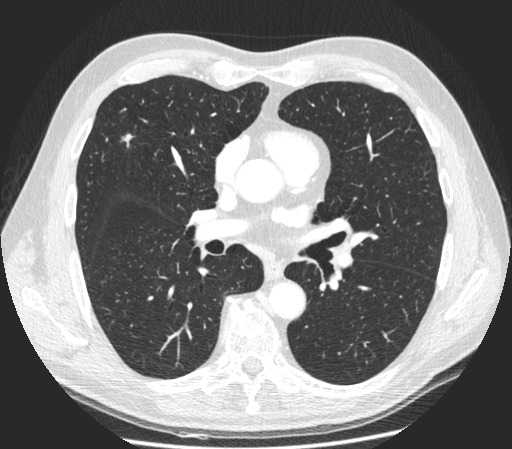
CT of the lungs, transverse slice through the mid lungs, lung window settings.
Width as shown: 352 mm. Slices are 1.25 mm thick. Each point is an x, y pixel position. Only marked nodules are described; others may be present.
- Findings: This slice shows a solid nodule of about 8 x 5 mm in the mid zone of the right lung, anterior. This slice passes near its lower edge.
- Position: It lies at (128, 138).